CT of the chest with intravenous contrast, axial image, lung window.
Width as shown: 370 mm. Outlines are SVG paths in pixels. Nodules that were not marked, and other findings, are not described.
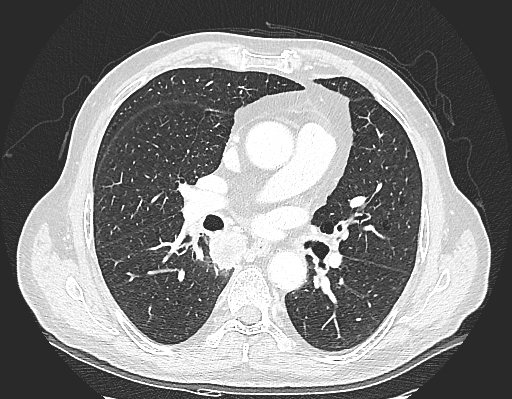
- Findings: Solid mass in the right mid lung, against the mediastinum or hilum, about 3.3 x 2.8 cm.
- Appearance: It is of uniform soft-tissue density and hides the vessels within it.
- Position: M238 229L226 233L217 234L209 241V255L212 263H214L219 270H230L234 268L247 250L248 239L242 235L240 230Z.
- Impression: Solid mass in the mid zone of the right lung, 3.3 cm.